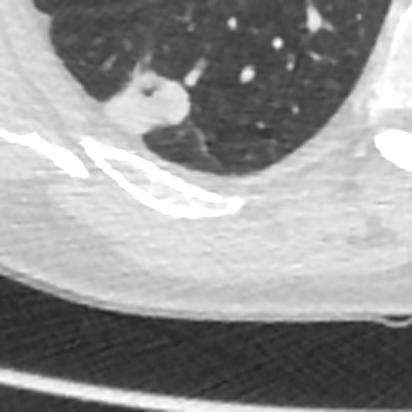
Chest CT, series of seven magnified axial images, cranial to caudal, lung window (level -500, width 1500 HU).
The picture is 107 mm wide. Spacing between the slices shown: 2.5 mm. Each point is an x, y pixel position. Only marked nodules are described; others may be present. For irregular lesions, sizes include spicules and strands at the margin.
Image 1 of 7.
Solid nodule in the lung, about 14 x 12 mm.
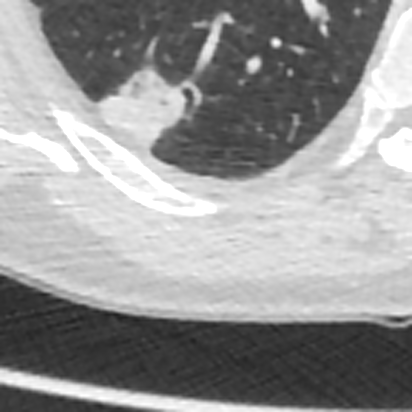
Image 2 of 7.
At this level it is about 18 x 14 mm.
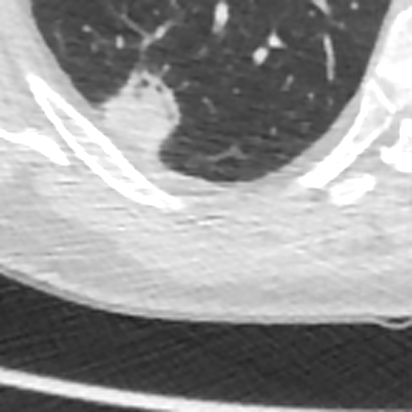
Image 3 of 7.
It measures about 20 x 18 mm on this slice. It is dense throughout, with no ground-glass part.
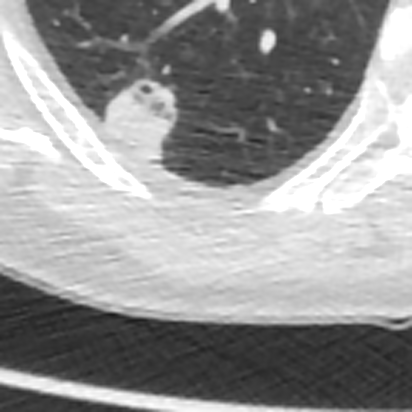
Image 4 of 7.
At this level it is about 19 x 15 mm.
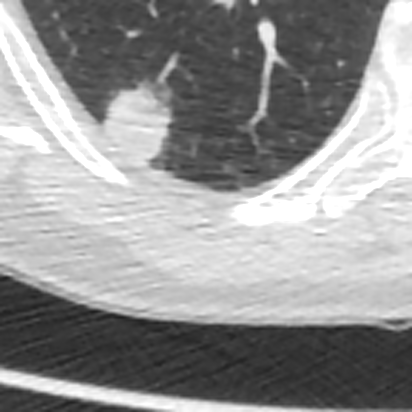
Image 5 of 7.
It measures about 19 x 17 mm on this slice.
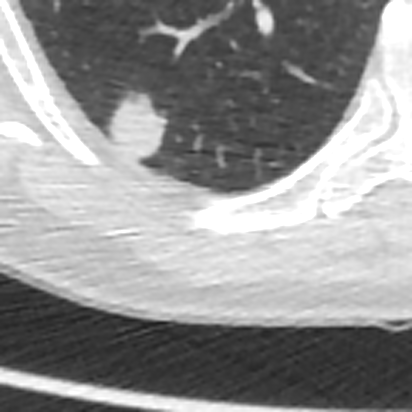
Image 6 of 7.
About 14 x 13 mm here.
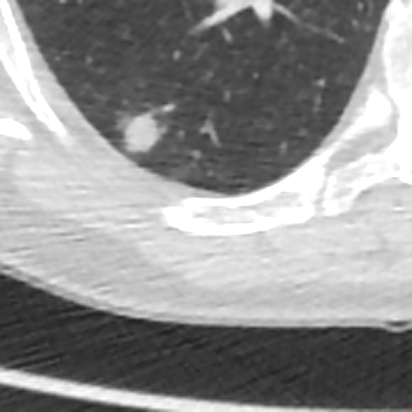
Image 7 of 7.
At this level it is about 8 mm. Location on the image: (142, 133).
Conclusion: Solid nodule in the lung, up to 20 mm on these images.